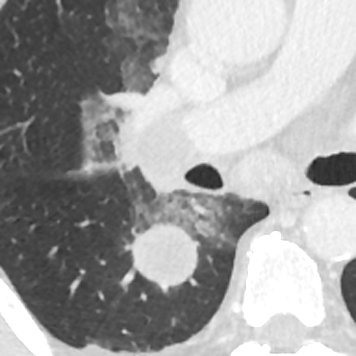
Chest CT, magnified axial slice, lung window settings.
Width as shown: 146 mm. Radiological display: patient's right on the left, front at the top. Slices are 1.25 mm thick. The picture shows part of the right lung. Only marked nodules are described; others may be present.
On this image: There is a solid lung mass in the right lung, measuring about 27 by 24 mm.